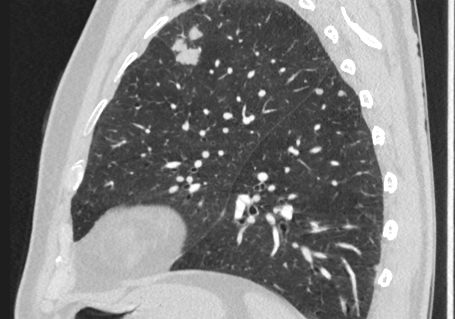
Thoracic CT, sagittal reformat, lung window.
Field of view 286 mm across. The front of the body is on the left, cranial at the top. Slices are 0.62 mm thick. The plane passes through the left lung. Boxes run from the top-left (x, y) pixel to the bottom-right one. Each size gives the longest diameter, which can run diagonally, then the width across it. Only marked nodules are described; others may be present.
Lung nodule in the left lung, posterior, about 5 mm. Its bounding box is (316, 88) to (322, 94).